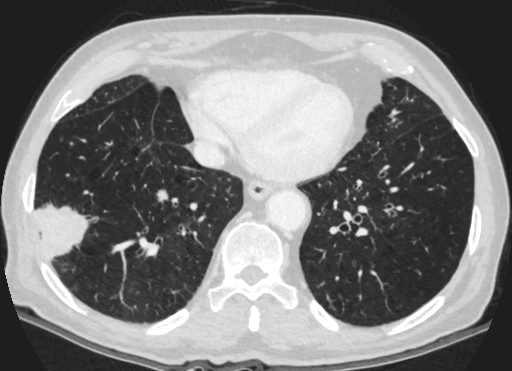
Chest CT with intravenous contrast, an overview slice, then enlarged views.
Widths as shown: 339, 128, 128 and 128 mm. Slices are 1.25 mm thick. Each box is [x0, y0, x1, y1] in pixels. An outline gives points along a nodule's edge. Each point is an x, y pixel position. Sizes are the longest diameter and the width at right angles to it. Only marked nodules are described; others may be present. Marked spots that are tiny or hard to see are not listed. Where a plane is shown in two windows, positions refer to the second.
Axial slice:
Two lesions are seen on this slice. (1) Solid mass, 37 x 35 mm, in the right lower lobe, abutting the pleura, outline 69,206 56,208 50,205 44,209 37,210 34,214 39,234 49,258 60,254 71,244 77,243 86,229 87,219 80,212 75,212. (2) 7 x 4 mm solid nodule in the right lower zone, within [159, 191, 166, 199].
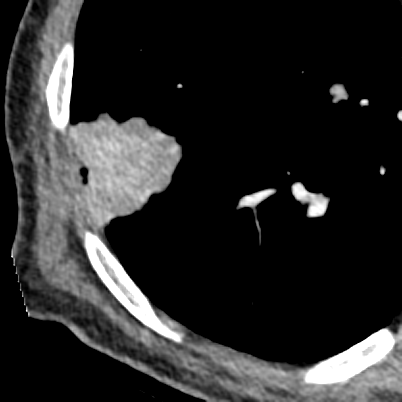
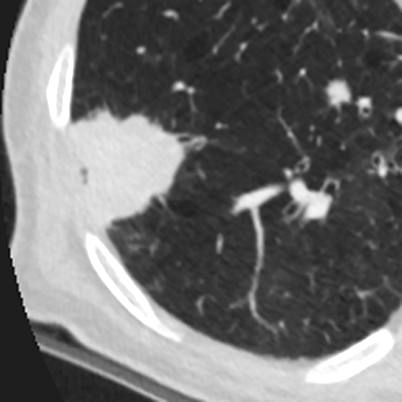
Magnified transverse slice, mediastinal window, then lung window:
There are two pulmonary lesions on this slice. (1) Solid mass, 37 x 35 mm, in contact with the chest wall pleura, outline 171,129 157,127 145,115 118,119 107,112 92,121 78,123 71,132 81,173 103,224 126,215 169,183 182,157 182,142. (2) Solid nodule, 6 x 4 mm, outline 333,84 331,94 336,101 344,101 347,98 344,89 337,83.
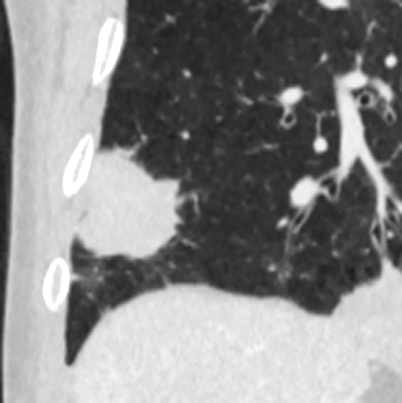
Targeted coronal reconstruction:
Solid mass in the lung, about 36 x 34 mm. Its outline runs through 116,148 100,155 89,170 89,201 76,224 76,233 92,251 152,254 174,233 174,185 156,183 135,166 129,151.
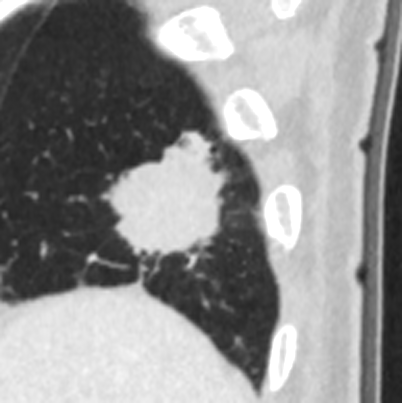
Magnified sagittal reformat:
A solid mass is seen in the lung; it measures about 39 x 31 mm on this plane. Its outline runs through 204,145 168,148 160,164 140,167 123,180 116,192 122,235 141,248 170,251 213,231 224,185 207,170 205,162 214,154.
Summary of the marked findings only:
These slices show two lesions in the right lung.